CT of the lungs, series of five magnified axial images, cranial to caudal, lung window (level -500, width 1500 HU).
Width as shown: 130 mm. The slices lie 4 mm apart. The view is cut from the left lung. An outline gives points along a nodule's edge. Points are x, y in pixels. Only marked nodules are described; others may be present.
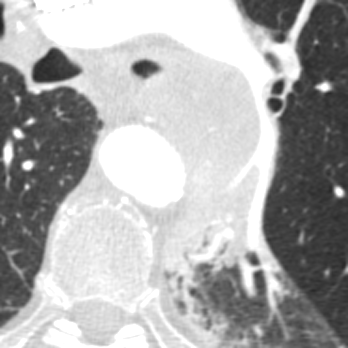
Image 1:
There is a solid lung mass in the left lung, against the mediastinum or hilum, measuring about 55 by 40 mm. Its edge follows 160,52 164,77 147,87 139,102 164,114 166,129 192,173 206,167 213,183 221,185 255,154 260,125 255,99 238,70 200,55.
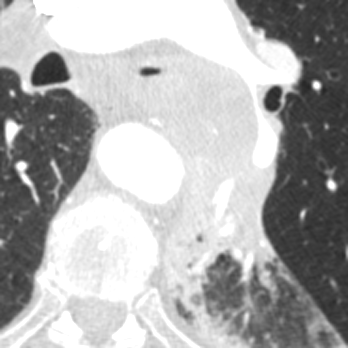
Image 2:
It measures about 49 by 36 mm on this slice. Outline: 164,57 167,72 145,83 139,98 171,126 177,147 187,155 222,163 251,153 257,146 257,124 238,74 211,62.
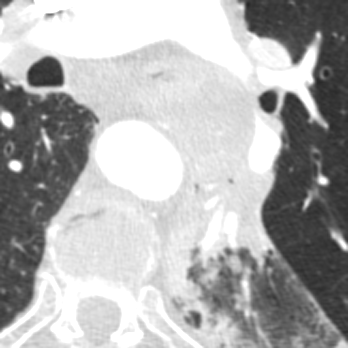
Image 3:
About 52 by 35 mm here. Its edge follows 144,63 144,67 162,69 166,76 164,81 145,83 141,100 147,110 192,149 197,176 222,178 238,160 251,128 251,96 225,71 184,58.
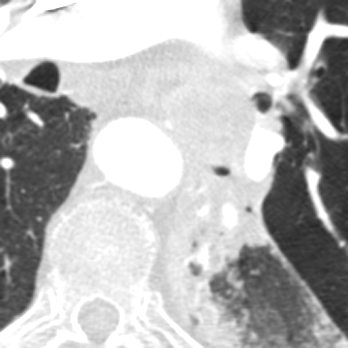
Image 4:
About 46 by 33 mm here. Outline: 153,68 145,93 145,108 169,117 175,140 195,160 231,162 243,150 251,134 251,100 240,89 232,74 226,68 207,62 196,62 192,66.
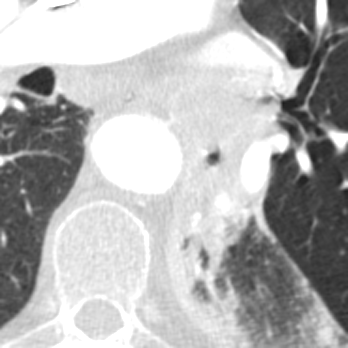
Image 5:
About 30 by 25 mm here. This slice passes near its lower edge. Outline: 175,98 175,119 188,143 195,148 216,148 226,140 230,140 240,124 253,117 251,108 237,95 228,94 215,85 192,85 185,94.
IMPRESSION: Solid lung mass in the left lung, up to 55 mm on these images.